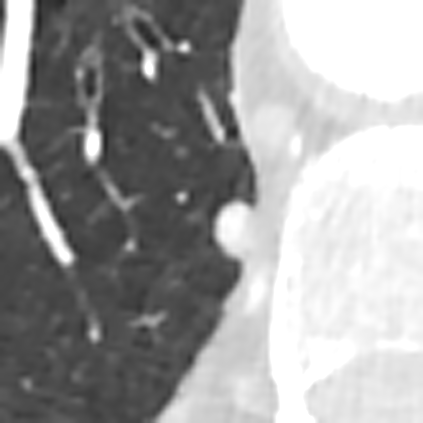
CT of the chest, series of three magnified axial images, cranial to caudal, lung window settings.
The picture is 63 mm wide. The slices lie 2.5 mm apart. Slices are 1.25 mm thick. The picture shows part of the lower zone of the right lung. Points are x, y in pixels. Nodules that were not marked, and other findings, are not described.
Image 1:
Ovoid solid pulmonary nodule in the right lower zone, about 8 x 6 mm. It is of uniform soft-tissue density and hides the vessels within it. Position: (234, 234).
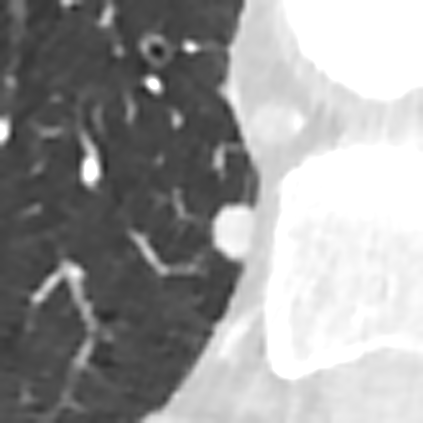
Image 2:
Ovoid solid pulmonary nodule in the right lower lung, about 9 x 6 mm. It lies at (236, 232).
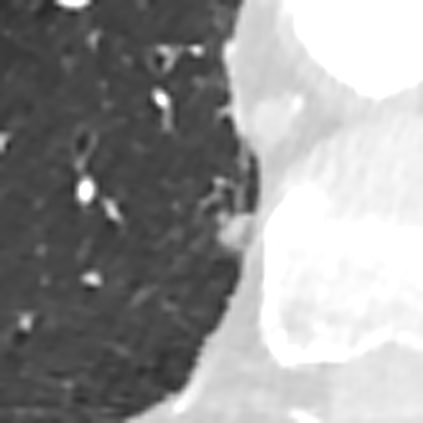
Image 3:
A solid pulmonary nodule is seen in the right lower lung; it measures about 6 mm on this slice. Location on the image: (234, 229).
Conclusion: Solid pulmonary nodule in the right lower zone. It is 8 x 6 mm at its widest and spans 8 mm craniocaudally.